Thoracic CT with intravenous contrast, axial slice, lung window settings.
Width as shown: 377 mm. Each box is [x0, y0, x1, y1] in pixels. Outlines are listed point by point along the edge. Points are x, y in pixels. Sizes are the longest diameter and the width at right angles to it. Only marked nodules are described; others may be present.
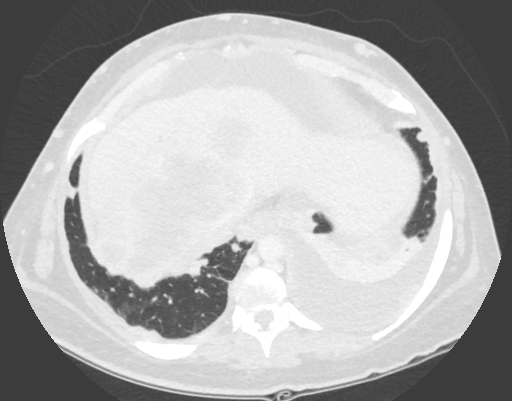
{"findings": "This slice shows two pulmonary nodules. (1) Nodule, 20 x 11 mm, in the lower zone of the right lung, outline 206,259 193,262 184,270 183,273 185,273 191,278 199,276 199,268 206,266. (2) Nodule, 9 mm, within [232, 243, 242, 253].", "impression": "Multiple pulmonary nodules, up to 20 mm here."}